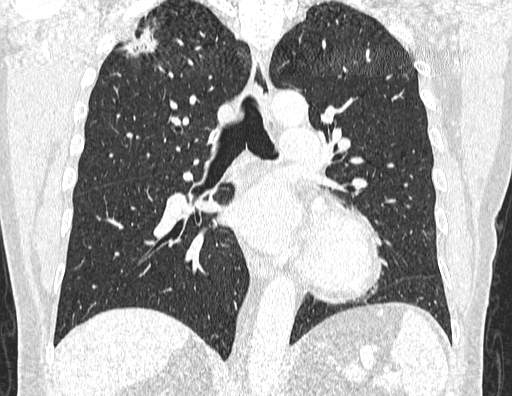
CT of the chest, contrast-enhanced, coronal reformatted image, lung window.
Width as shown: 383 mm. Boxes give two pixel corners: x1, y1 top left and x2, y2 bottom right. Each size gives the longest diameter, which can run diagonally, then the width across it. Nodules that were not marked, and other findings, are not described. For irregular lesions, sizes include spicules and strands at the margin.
An irregular solid lung mass is seen in the right apical lung; it measures about 33 x 21 mm on this plane. Its bounding box is x1=124 y1=24 x2=160 y2=53.